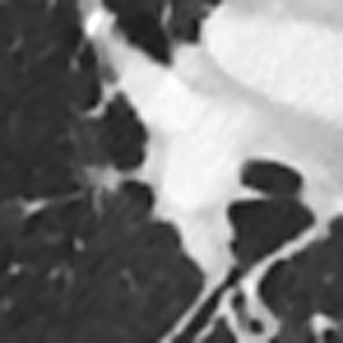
CT of the chest, series of four enlarged axial images, cranial to caudal, lung window.
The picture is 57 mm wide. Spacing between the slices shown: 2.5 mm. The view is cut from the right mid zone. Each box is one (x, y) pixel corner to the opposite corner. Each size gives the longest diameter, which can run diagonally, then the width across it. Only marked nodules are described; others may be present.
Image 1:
This slice shows a solid lesion of about 0.4 x 0.4 cm in the right mid lung. This slice passes near its upper edge. Position: (99, 169) to (124, 189).
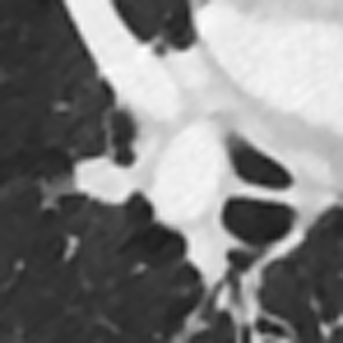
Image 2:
A solid lesion is seen in the mid zone of the right lung, against the mediastinum or hilum; it measures about 1.0 x 0.7 cm on this slice. Location on the image: (79, 158) to (138, 203).
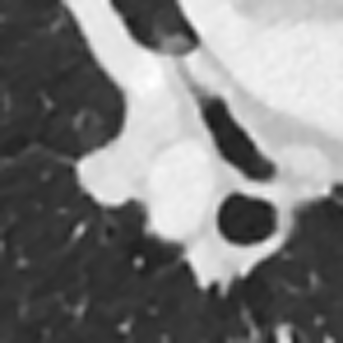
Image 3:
There is a solid lesion in the right mid zone, against the mediastinum or hilum, measuring about 1.1 x 0.8 cm. It is of uniform soft-tissue density and hides the vessels within it. It lies within (79, 149) to (138, 207).
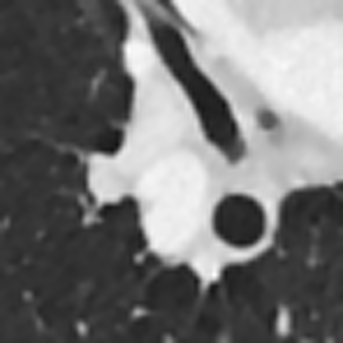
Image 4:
This slice shows a solid lesion of about 0.8 x 0.5 cm in the mid zone of the right lung. It lies within (93, 158) to (124, 203).
Conclusion: Solid lesion in the right mid lung, up to 1.1 cm on these images.